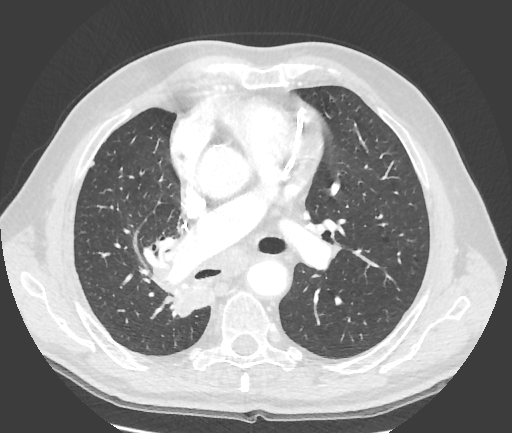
Thoracic CT, four axial slices from top to bottom, lung window settings.
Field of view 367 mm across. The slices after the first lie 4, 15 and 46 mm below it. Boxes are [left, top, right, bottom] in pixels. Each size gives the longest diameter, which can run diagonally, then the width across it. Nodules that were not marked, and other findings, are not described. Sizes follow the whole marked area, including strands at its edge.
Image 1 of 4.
Irregularly shaped solid mass in the right mid lung, posterior, abutting the mediastinal or hilar structures, about 3.0 x 1.7 cm. Location on the image: [174, 290, 212, 317].
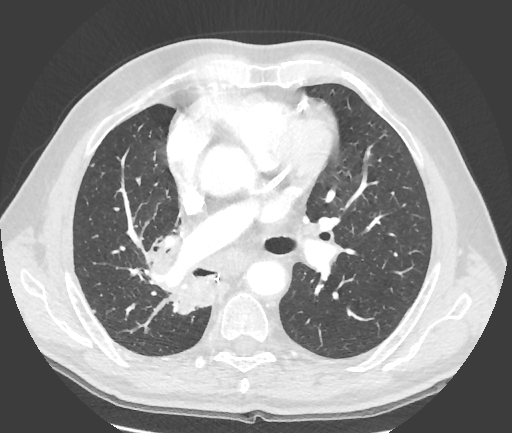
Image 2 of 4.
About 3.1 x 2.1 cm here. It is dense throughout, with no ground-glass part. Its bounding box is [175, 280, 213, 315].
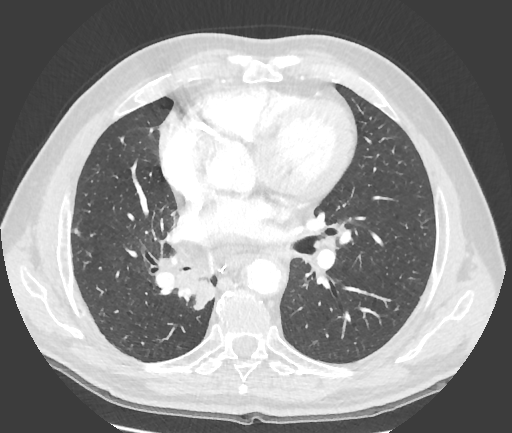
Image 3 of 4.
At this level it is about 3.4 x 2.2 cm. It lies within [176, 269, 216, 308].
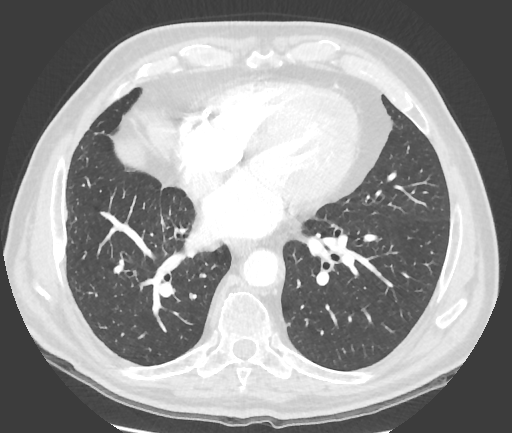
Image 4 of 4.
No nodule is recorded at this level.
IMPRESSION: Solid mass in the right mid zone, up to 3.4 cm on these images.